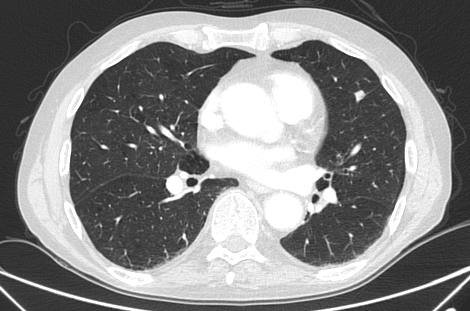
Chest CT with intravenous contrast, axial slice, lung window settings.
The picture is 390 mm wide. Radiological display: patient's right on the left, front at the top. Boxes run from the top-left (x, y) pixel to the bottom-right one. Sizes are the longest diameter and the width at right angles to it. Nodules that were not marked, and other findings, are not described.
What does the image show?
Nodule in the left lung, anteriorly, about 11 x 9 mm.
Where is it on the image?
Its bounding box is (355, 91) to (365, 102).